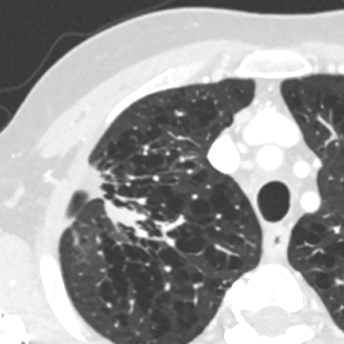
Chest CT, seven magnified axial slices from top to bottom, lung window settings.
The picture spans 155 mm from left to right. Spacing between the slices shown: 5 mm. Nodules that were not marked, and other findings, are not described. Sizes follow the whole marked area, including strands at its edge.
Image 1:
A solid mass is seen in the lung; it measures about 4.2 x 1.6 cm on this slice.
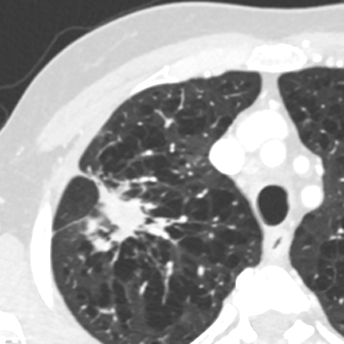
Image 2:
This slice shows a solid mass of about 4.2 x 3.3 cm in the lung.
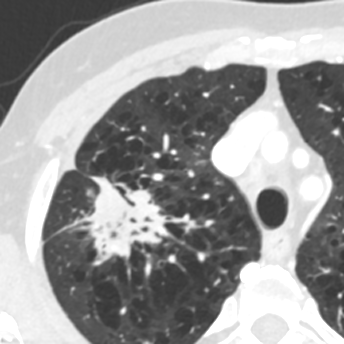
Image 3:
There is a solid mass in the lung, measuring about 4.2 x 3.4 cm.
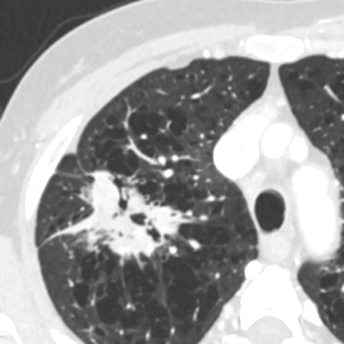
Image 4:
A solid mass is seen in the lung; it measures about 5.5 x 3.9 cm on this slice.
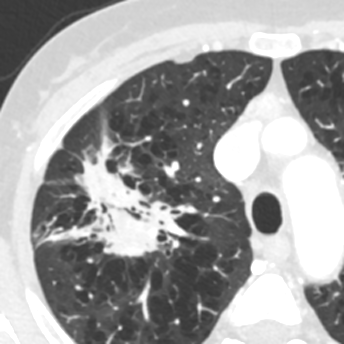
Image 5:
This slice shows an irregular solid mass of about 5.6 x 3.4 cm in the lung.
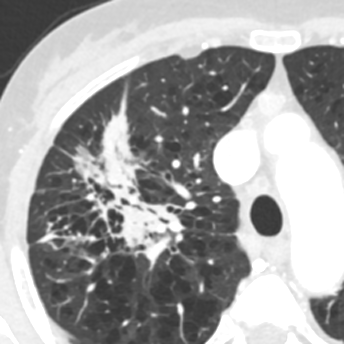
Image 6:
This slice shows a solid mass of about 6.5 x 3.4 cm in the lung.
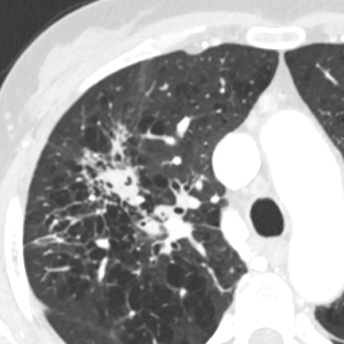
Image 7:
A solid mass is seen in the lung; it measures about 2.3 x 1.4 cm on this slice.
Conclusion: Solid mass in the lung, up to 6.5 cm on these images.